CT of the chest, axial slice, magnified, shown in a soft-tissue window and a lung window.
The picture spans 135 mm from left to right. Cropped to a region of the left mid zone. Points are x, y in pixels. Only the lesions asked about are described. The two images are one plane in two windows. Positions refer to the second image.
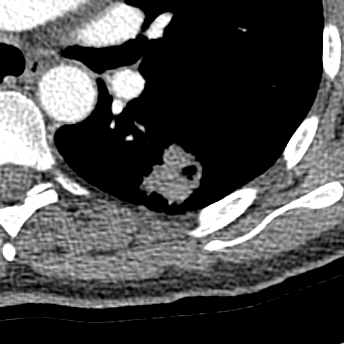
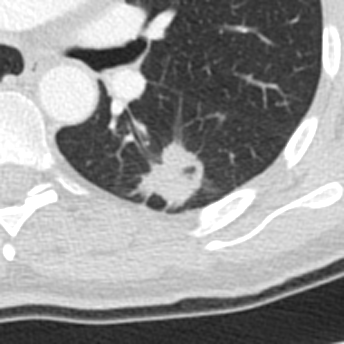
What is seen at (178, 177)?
Solid nodule in the left mid zone, about 28 by 26 mm. It is of uniform soft-tissue density and hides the vessels within it. It is of soft-tissue attenuation, about 20 HU.